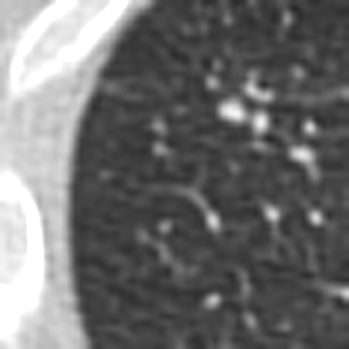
Thoracic CT, targeted axial slice, lung window (level -500, width 1500 HU).
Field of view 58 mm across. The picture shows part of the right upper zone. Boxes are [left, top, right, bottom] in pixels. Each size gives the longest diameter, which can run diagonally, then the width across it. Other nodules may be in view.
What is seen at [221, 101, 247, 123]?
Lung nodule in the right upper lung, about 0.5 x 0.4 cm.